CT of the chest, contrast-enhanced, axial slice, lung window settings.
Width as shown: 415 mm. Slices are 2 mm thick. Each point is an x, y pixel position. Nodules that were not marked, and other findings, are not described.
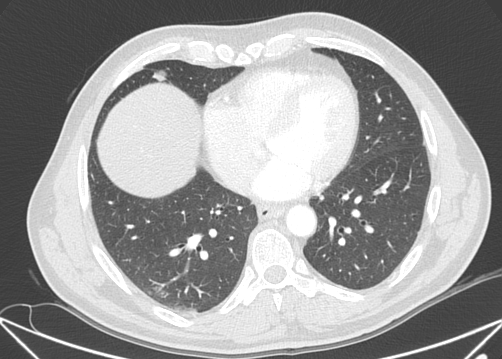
A solid nodule is seen in the lower zone of the right lung, anteriorly; it measures about 12 by 11 mm on this slice. Position: (161, 75).